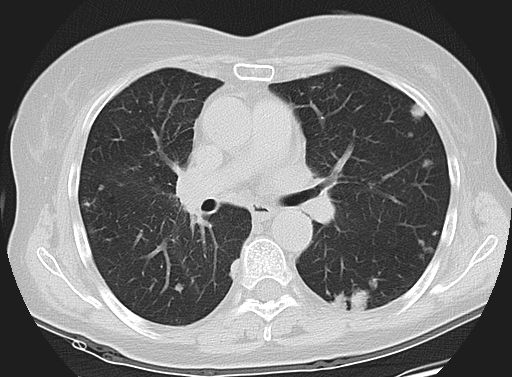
Thoracic CT, axial image, lung window settings.
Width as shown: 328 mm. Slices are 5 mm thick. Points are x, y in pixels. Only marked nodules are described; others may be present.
Eight nodules are seen on this slice. (1) Nodule, 5 by 3 mm, in the right mid zone, at (101, 188). (2) Nodule, 6 mm, in the mid zone of the right lung, posteriorly, away from the chest wall, at (179, 288). (3) 13 by 4 mm nodule in the mid zone of the right lung, posterior, at (234, 265). (4) Solid nodule, 14 by 14 mm, in the left lower lobe, posterior, at (359, 299). (5) 4 mm nodule in the left mid lung, anterior, at (411, 135). (6) 10 by 8 mm nodule in the left mid lung, anterior, abutting the pleura, at (416, 111). (7) Nodule, 8 by 6 mm, in the left mid zone, subpleural, at (427, 164). (8) 6 by 3 mm nodule in the mid zone of the left lung, in contact with the chest wall pleura, at (436, 233).